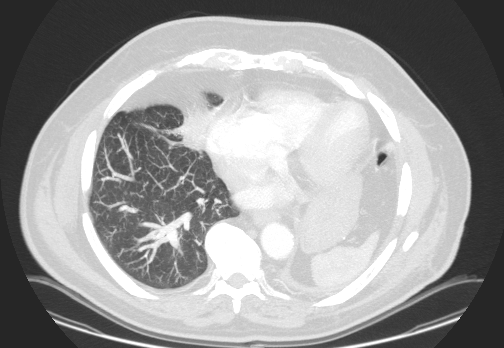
Thoracic CT, 9 mm axial MIP, lung window.
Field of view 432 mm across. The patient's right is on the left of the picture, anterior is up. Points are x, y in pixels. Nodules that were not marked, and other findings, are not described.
- Findings: This projection shows a solid mass of about 4.9 x 2.8 cm in the lung, anteriorly.
- Position: It lies at (194, 131).
- Impression: Solid mass in the lung, 4.9 cm.